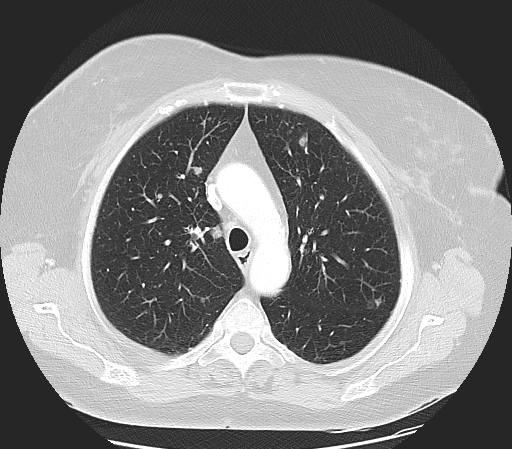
CT of the lungs, contrast-enhanced, whole-chest slice followed by magnified views.
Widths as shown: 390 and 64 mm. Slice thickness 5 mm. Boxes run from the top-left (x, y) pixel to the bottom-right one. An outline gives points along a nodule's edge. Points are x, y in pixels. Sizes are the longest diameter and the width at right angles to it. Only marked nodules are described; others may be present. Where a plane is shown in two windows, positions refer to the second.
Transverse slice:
This slice shows five pulmonary nodules. (1) 0.4 x 0.4 cm nodule in the right upper zone, surrounded by aerated lung, at (160, 195). (2) 0.6 x 0.5 cm nodule in the right upper zone, anterior, within (194, 168) to (201, 174). (3) 1.1 x 0.9 cm nodule in the right upper zone, abutting the mediastinal or hilar structures, within (211, 225) to (222, 238). (4) 0.8 x 0.6 cm nodule in the left upper zone, anteriorly, within (299, 136) to (307, 145). (5) Nodule, 0.6 x 0.4 cm, in the upper zone of the left lung, posterior, close to the pleura, at (378, 301).
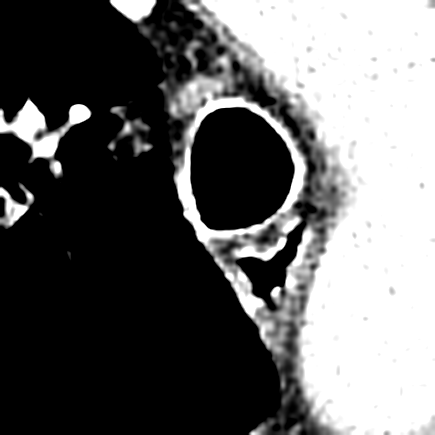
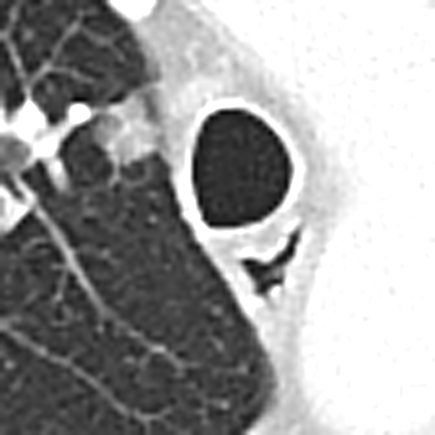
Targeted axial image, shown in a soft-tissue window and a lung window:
Nodule in the right upper lung, against the mediastinum or hilum, about 1.1 x 0.9 cm. Its edge follows 147,95 111,109 99,126 99,147 116,164 132,164 159,147.
IMPRESSION: Multiple pulmonary nodules in both lungs.